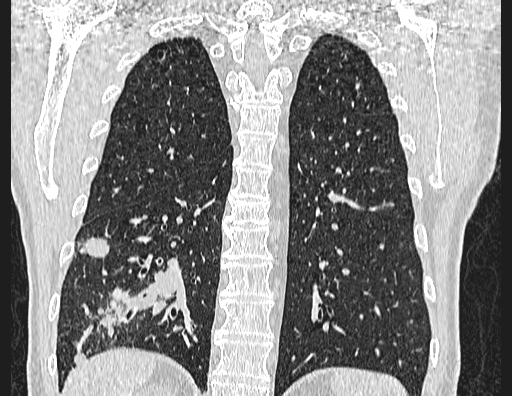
Chest CT, non-contrast, coronal reconstruction, lung window (level -450, width 1500 HU).
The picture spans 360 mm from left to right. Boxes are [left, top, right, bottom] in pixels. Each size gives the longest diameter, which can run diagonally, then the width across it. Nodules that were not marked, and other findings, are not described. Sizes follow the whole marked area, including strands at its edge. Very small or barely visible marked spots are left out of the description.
Description: At least two lesions are seen on this plane. (1) 2.2 x 1.4 cm solid nodule in the right lung, within [79, 238, 109, 256]. (2) Solid mass, 6.5 x 2.2 cm, in the right lower lung, within [98, 286, 183, 336].
Impression: Multiple pulmonary lesions in the right lung, up to 6.5 cm here.